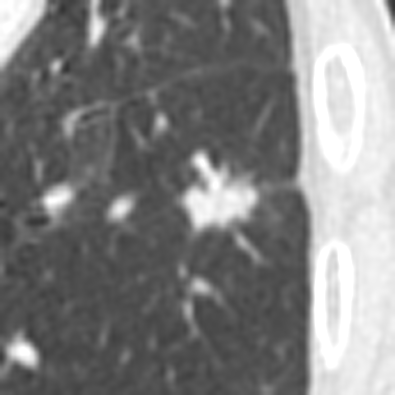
CT of the chest, four enlarged axial slices from top to bottom, lung window.
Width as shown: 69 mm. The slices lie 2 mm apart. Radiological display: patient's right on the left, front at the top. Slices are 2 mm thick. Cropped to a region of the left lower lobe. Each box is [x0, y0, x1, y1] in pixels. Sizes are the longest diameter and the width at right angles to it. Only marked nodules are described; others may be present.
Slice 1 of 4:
Solid pulmonary nodule in the left lower lobe, close to the pleura, about 1.5 x 1.2 cm. It is of uniform soft-tissue density and hides the vessels within it. It lies within [184, 156, 256, 232].
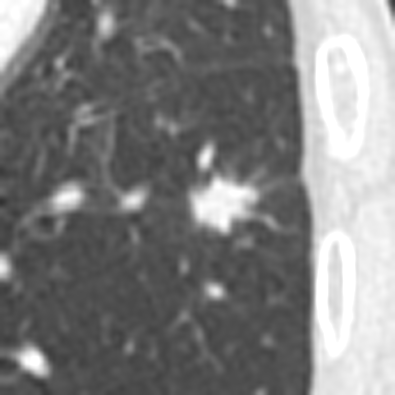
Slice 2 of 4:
This slice shows a solid pulmonary nodule of about 1.3 x 1.0 cm in the left lower lobe, close to the pleura. Its bounding box is [188, 179, 261, 238].
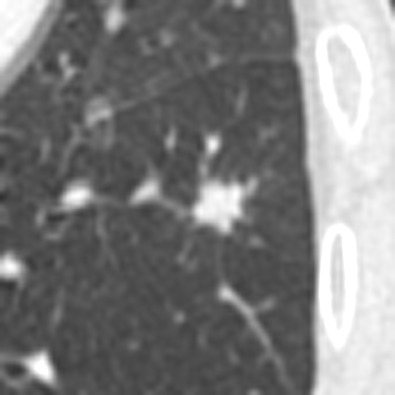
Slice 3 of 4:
This slice shows a solid pulmonary nodule of about 1.2 x 1.2 cm in the left lower lobe, peripheral. Position: [185, 179, 252, 242].
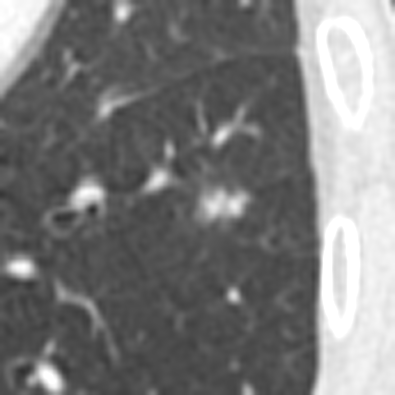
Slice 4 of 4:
This slice shows a solid pulmonary nodule of about 0.9 x 0.6 cm in the left lower lobe. It lies within [202, 188, 251, 219].
IMPRESSION: Solid pulmonary nodule in the left lower lobe, up to 1.5 cm on these images.